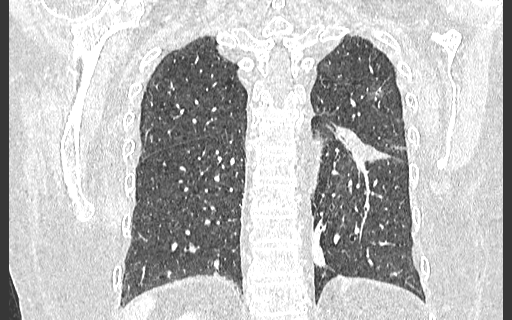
CT of the lungs, coronal reconstruction, lung window settings.
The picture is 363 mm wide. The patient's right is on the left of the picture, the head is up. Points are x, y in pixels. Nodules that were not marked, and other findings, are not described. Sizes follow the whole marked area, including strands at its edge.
Lobulated or irregular solid mass in the left mid lung, about 45 by 24 mm. It is dense throughout, with no ground-glass part. Location on the image: (360, 152).